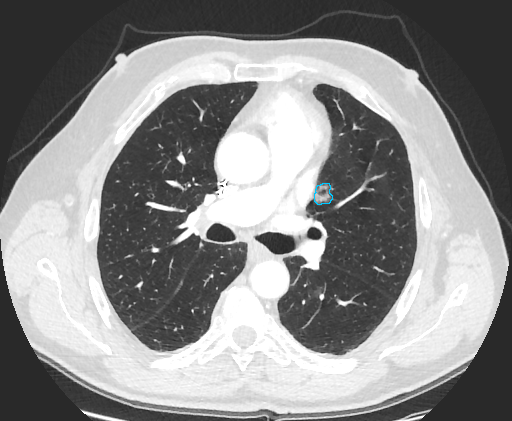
CT of the chest with intravenous contrast, axial image, lung window settings.
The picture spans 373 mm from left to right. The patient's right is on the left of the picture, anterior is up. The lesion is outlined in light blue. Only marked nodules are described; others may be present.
Findings: A subsolid nodule is seen in the mid zone of the left lung, against the mediastinum or hilum; it measures about 1.6 x 1.3 cm on this slice.
IMPRESSION: Subsolid nodule in the left mid zone, 1.6 cm.